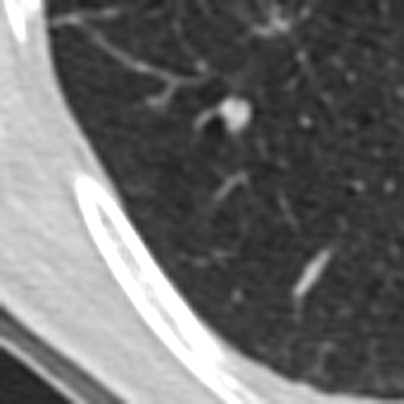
CT of the lungs, enlarged transverse slice, lung window (level -450, width 1500 HU).
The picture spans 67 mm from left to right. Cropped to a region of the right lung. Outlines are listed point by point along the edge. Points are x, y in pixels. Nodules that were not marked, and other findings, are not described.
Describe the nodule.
This slice shows a pulmonary nodule of about 6 mm in the right lung.
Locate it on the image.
Outline: (224, 101) (219, 111) (228, 129) (245, 131) (250, 106) (244, 100).